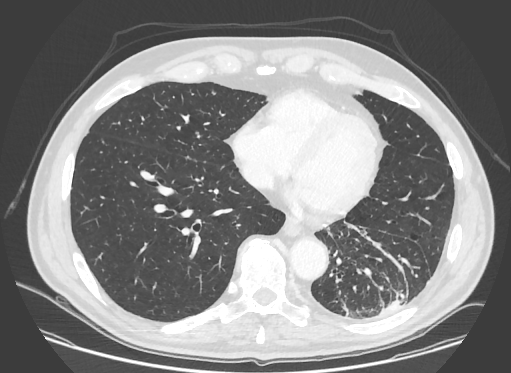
Thoracic CT, contrast-enhanced, series of six axial images, cranial to caudal, lung window.
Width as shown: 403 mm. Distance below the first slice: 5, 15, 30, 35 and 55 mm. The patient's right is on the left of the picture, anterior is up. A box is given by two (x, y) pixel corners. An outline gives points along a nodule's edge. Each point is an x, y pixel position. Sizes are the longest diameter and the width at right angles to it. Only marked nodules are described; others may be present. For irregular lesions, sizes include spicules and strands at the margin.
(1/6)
Solid lesion in the left lower lobe, posterior, about 2.0 x 0.8 cm. Its edge follows (399, 302) (397, 300) (388, 308) (382, 309) (379, 316) (386, 315) (401, 307) (399, 305).
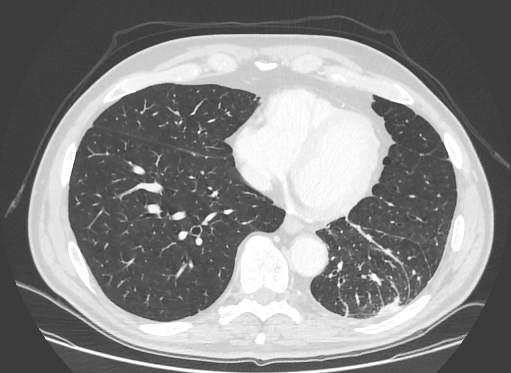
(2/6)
A solid lesion is seen in the left lower lobe, posterior, against the costal pleura; it measures about 2.4 x 1.1 cm on this slice. It is of uniform soft-tissue density and hides the vessels within it. Its bounding box is (376, 297)-(403, 317).
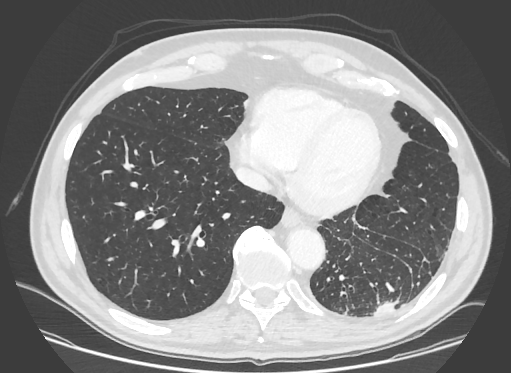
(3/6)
This slice shows a solid lesion of about 2.1 x 1.0 cm in the left lower lobe, posterior, against the costal pleura. Position: (374, 302)-(396, 317).
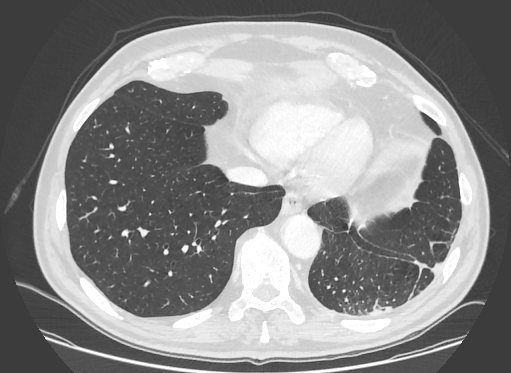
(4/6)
This slice shows an elongated opacity of about 1.8 x 0.5 cm in the left lower lobe, posterior. It is larger on the slices above. Its bounding box is (371, 307)-(393, 315).
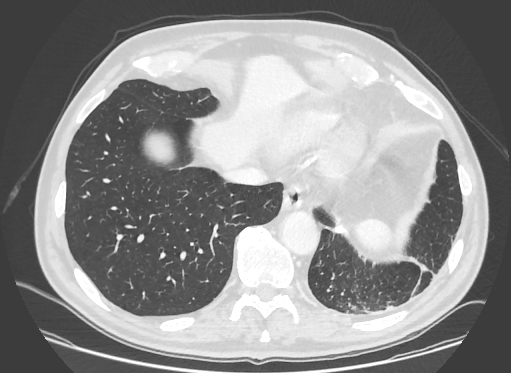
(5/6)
An elongated, band-like lesion is seen in the left lower lobe, posterior; it measures about 2.2 x 0.4 cm on this slice. This slice passes near its lower edge. Its edge follows (396, 307) (389, 307) (385, 311) (372, 312) (370, 314) (385, 313) (395, 309).
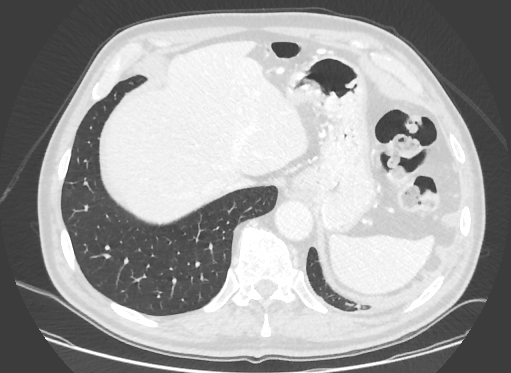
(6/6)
No marked nodule on this slice.
Summary: Solid lesion in the left lower lobe, up to 2.4 cm on these images.